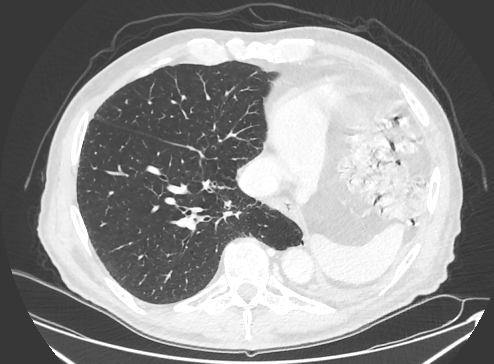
CT of the chest, series of six axial images, cranial to caudal, lung window settings.
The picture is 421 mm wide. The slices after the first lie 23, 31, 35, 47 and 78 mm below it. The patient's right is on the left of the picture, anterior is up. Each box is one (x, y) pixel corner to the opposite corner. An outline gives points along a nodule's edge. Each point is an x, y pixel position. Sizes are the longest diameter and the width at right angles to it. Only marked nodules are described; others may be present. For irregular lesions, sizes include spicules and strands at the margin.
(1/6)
No nodule is recorded at this level.
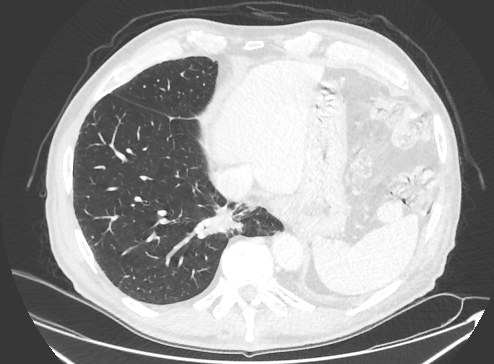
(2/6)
There is a solid mass in the lung, measuring about 36 x 24 mm. It lies within (202, 206) to (243, 236).
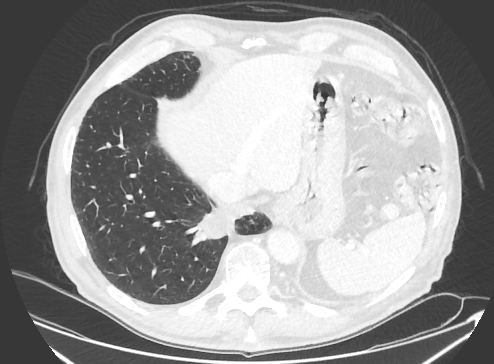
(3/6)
A lobulated or irregular solid mass is seen in the lung; it measures about 51 x 30 mm on this slice. It lies within (195, 203) to (250, 239).
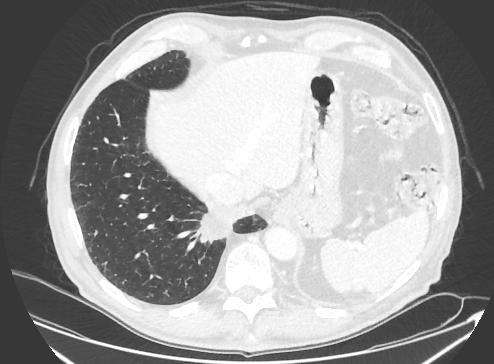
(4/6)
There is a solid mass in the lung, measuring about 35 x 28 mm. Position: (195, 211) to (233, 243).
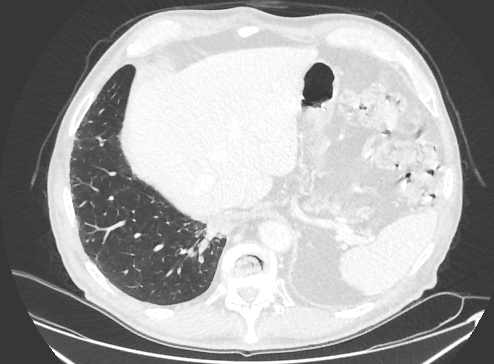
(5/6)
Solid mass in the lung, about 47 x 20 mm. Its edge follows 233,211 222,214 219,219 208,224 201,247 199,249 198,248 199,254 202,254 212,241 221,241 225,235 228,235 231,232 232,227 236,222.
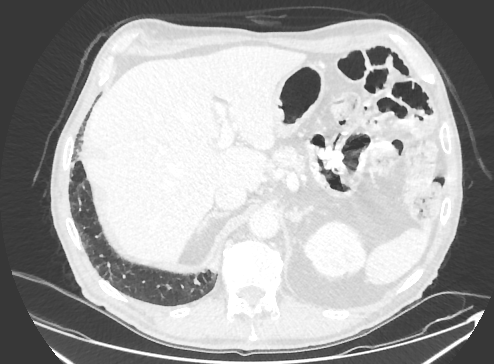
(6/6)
No nodule is recorded at this level.
IMPRESSION: Solid mass in the lung, up to 51 mm on these images.